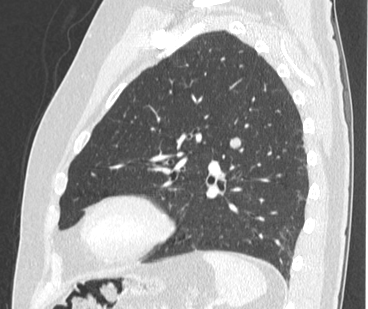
Chest CT, sagittal reformatted image, lung window (level -600, width 1500 HU).
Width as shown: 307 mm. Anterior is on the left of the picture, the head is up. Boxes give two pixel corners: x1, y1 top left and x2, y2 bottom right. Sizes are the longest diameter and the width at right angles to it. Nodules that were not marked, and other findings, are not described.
- Findings: There is a round solid nodule in the mid zone, measuring about 1.1 x 1.0 cm.
- Appearance: It is dense throughout, with no ground-glass part.
- Position: Its bounding box is x1=230 y1=137 x2=241 y2=149.
- Impression: Mid lung: solid nodule, 1.1 cm.